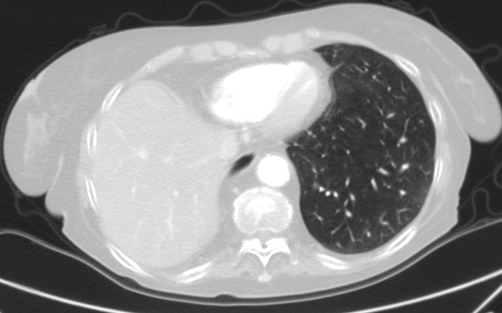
Chest CT, axial slice, lung window (level -450, width 1500 HU).
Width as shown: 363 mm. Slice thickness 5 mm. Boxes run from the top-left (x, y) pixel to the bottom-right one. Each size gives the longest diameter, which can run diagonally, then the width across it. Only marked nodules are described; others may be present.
FINDINGS: This slice shows a lesion of about 0.6 x 0.5 cm in the basal zone of the left lung. Position: (313, 182) to (319, 189).